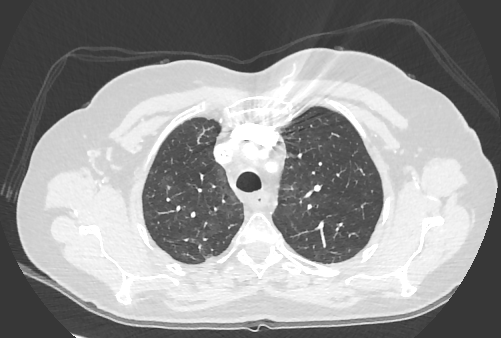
CT of the chest, series of four axial images, cranial to caudal, lung window.
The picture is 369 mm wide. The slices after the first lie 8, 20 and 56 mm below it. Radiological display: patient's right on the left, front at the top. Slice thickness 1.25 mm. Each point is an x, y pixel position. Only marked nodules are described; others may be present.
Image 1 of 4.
No nodule is recorded at this level.
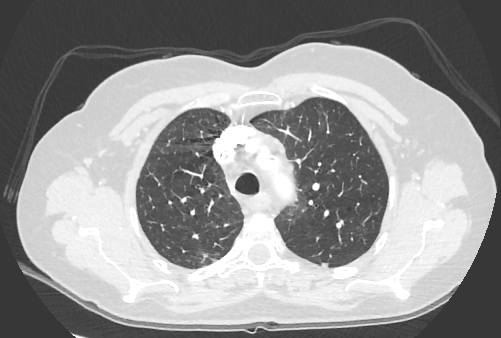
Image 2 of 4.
No nodule is marked on this slice.
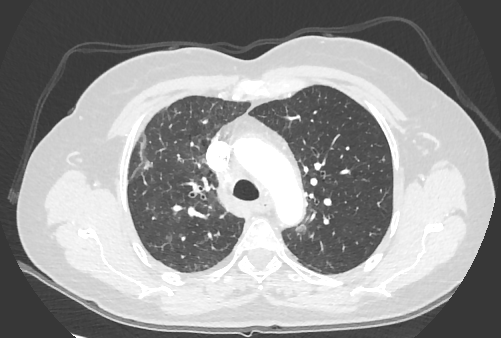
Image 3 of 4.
Solid lesion in the right upper lobe, about 6 x 3 mm. It is larger on the slices below. It lies at (147, 166).
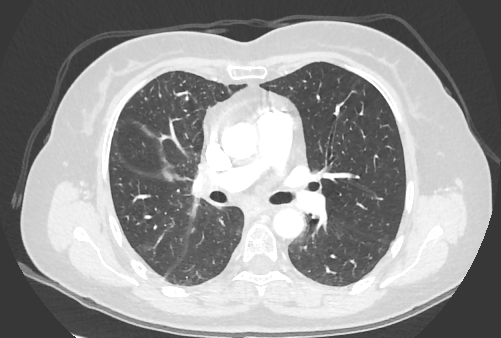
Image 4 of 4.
No marked nodule on this slice.
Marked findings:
Lesion in the right upper lobe, up to 6 mm on these images.